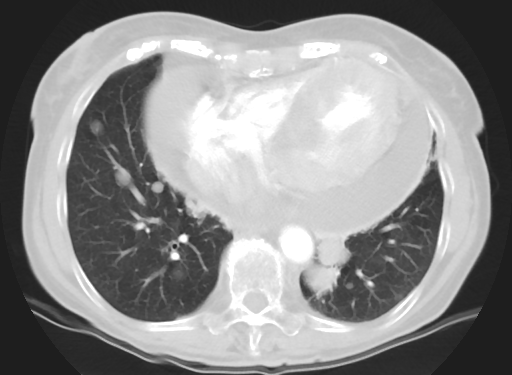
CT of the lungs, contrast-enhanced, axial slice, lung window (level -450, width 1500 HU).
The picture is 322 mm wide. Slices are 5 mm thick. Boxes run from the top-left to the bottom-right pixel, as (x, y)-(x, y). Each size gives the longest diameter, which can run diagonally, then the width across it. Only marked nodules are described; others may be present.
- Findings: This slice shows five pulmonary lesions. (1) Pulmonary nodule, 9 by 7 mm, in the right lower zone, anterior, within (92, 120)-(102, 133). (2) Pulmonary nodule, 13 by 11 mm, in the right lower zone, within (115, 167)-(131, 187). (3) 10 by 8 mm pulmonary nodule in the right lower lung, within (149, 181)-(163, 193). (4) Pulmonary nodule, 17 by 10 mm, in the right lower zone, within (182, 197)-(205, 219). (5) Solid lung mass, 42 by 24 mm, in the left lower lobe, within (304, 237)-(351, 297).
- Impression: Multiple pulmonary lesions in both lungs, up to 42 mm here.